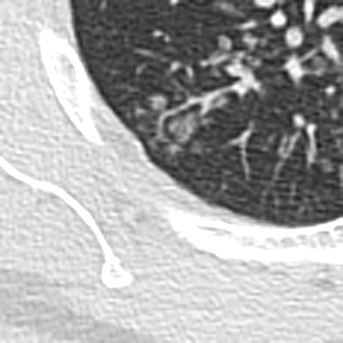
Thoracic CT, transverse slice, magnified, lung window settings.
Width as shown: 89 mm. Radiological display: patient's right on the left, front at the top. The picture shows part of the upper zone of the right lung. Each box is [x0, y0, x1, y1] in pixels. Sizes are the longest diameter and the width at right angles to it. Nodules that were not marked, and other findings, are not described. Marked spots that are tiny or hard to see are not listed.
On this image: This slice shows at least three nodules. (1) Nodule, 4 mm, in the right lung, within [152, 98, 165, 111]. (2) Nodule, 12 x 7 mm, in the upper zone of the right lung, peripheral, within [169, 116, 197, 156]. (3) 5 x 3 mm nodule in the right upper lung, peripheral, within [211, 93, 227, 108].
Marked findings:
Multiple pulmonary nodules, up to 12 mm here.